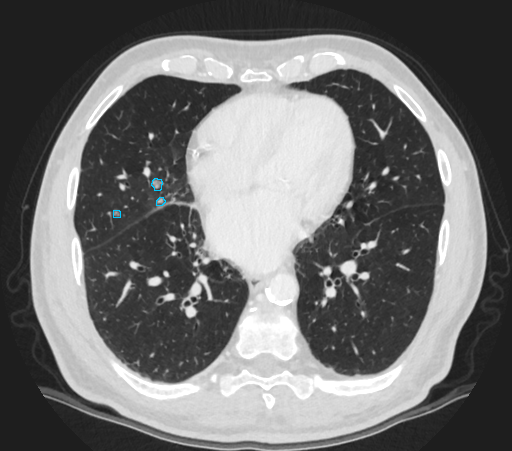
CT of the chest with intravenous contrast, axial image, lung window (level -450, width 1500 HU).
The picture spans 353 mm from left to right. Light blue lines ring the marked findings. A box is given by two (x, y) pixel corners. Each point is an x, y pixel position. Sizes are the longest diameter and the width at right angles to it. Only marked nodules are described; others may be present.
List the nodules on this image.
Three nodules are seen on this slice. (1) Pulmonary nodule, 5 mm, in the right lower zone, at (116, 213). (2) 7 mm pulmonary nodule in the right lower lung, surrounded by aerated lung, within (152, 179)-(161, 189). (3) Pulmonary nodule, 6 x 4 mm, in the right lower lung, away from the chest wall, within (157, 198)-(164, 204).